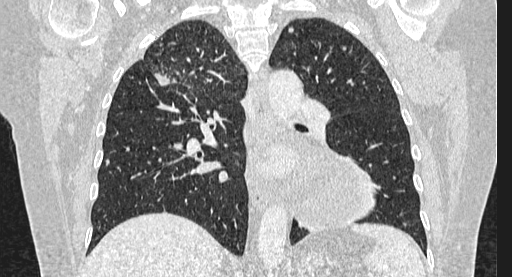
Chest CT with intravenous contrast, coronal reformat, lung window (level -450, width 1500 HU).
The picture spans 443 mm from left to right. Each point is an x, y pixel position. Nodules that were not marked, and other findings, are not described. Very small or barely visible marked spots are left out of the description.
At least three nodules are seen on this plane. (1) 3 mm lung nodule in the right upper lobe, at (161, 44). (2) 5 mm lung nodule in the right lung, at (237, 162). (3) Lung nodule, 6 mm, in the left upper lobe, at (291, 29).